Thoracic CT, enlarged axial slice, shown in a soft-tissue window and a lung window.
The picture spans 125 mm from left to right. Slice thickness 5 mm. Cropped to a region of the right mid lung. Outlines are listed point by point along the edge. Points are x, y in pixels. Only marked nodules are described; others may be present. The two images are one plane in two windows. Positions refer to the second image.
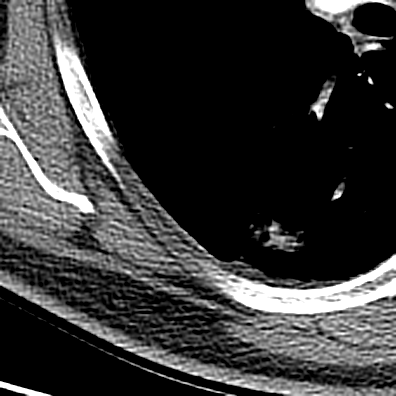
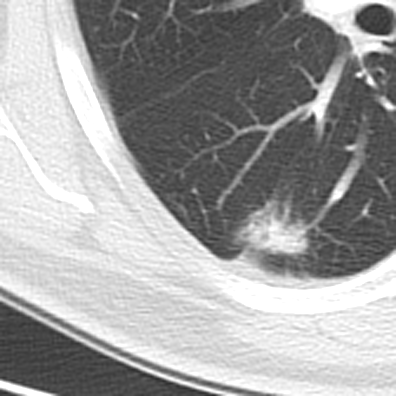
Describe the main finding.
There is a pulmonary nodule in the right mid lung, measuring about 2.2 x 1.5 cm.
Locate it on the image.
Its outline runs through 243,232 243,243 260,251 301,254 310,246 310,234 305,224 295,221 280,207 269,210 248,224.